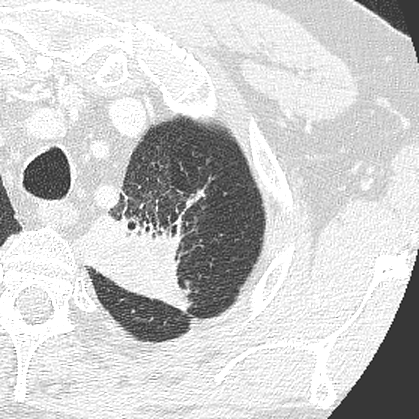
CT of the lungs, targeted axial slice, lung window settings.
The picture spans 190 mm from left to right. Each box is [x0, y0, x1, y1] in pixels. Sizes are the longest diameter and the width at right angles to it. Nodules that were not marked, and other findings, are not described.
On this image: A solid mass is seen in the lung; it measures about 57 x 40 mm on this slice. Position: [80, 218, 188, 310].